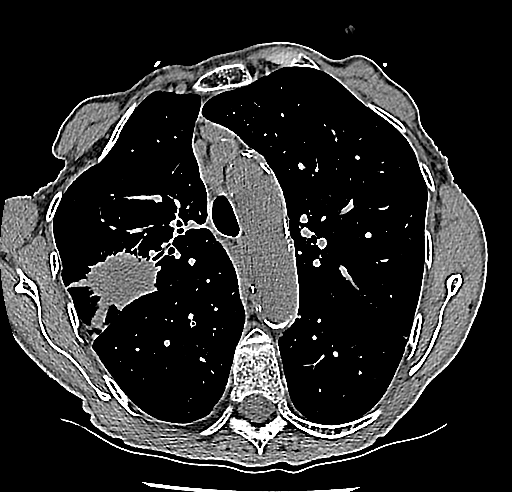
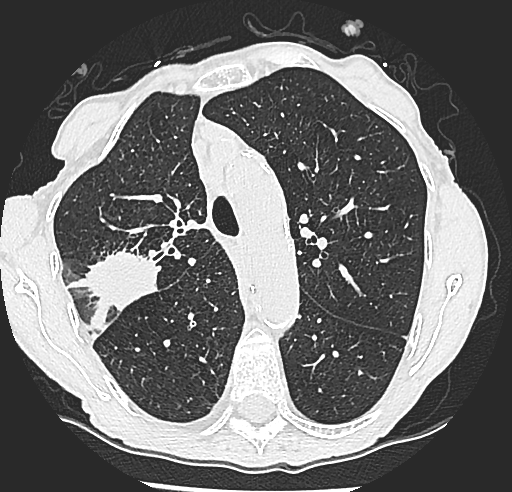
Thoracic CT, axial slice, mediastinal window, then lung window.
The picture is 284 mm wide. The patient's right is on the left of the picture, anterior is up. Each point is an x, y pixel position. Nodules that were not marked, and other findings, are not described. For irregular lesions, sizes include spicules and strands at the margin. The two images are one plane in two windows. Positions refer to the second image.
FINDINGS: This slice shows a group of merging nodules or irregular mass of about 5.7 x 4.0 cm in the right lung. It is of soft-tissue attenuation, about 40 HU. It lies at (120, 279).